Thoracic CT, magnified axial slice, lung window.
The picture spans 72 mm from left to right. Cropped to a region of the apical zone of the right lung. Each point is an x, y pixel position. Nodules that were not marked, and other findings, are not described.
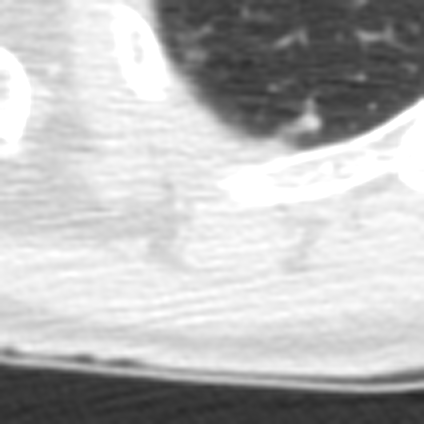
Description: Two nodules are seen on this slice. (1) Nodule, 4 mm, in the right lung, at (195, 57). (2) Nodule, 8 x 4 mm, in the right apical zone, at (312, 122).
Impression: Two pulmonary nodules, the largest 8 mm on this slice.